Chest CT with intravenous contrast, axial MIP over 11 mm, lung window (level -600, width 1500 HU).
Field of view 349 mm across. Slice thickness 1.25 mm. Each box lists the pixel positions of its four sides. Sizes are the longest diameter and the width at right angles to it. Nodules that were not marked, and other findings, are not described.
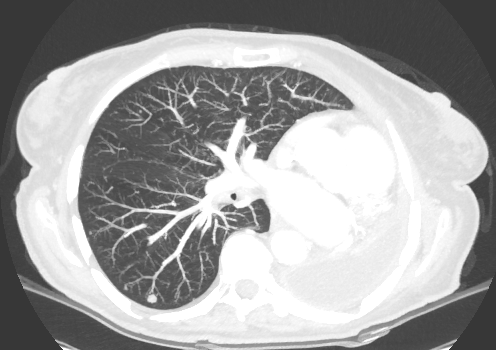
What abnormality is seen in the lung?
This projection shows a solid nodule of about 7 mm in the right lung, posteriorly.
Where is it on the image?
It lies within left=148, top=295, right=157, bottom=302.